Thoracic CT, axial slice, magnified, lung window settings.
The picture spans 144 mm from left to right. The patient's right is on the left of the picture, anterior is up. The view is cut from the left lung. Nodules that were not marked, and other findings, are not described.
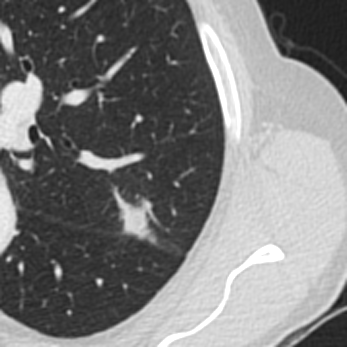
Findings: Solid lung nodule in the left lung, about 22 x 15 mm.
Impression: Solid lung nodule in the left lung, 22 mm.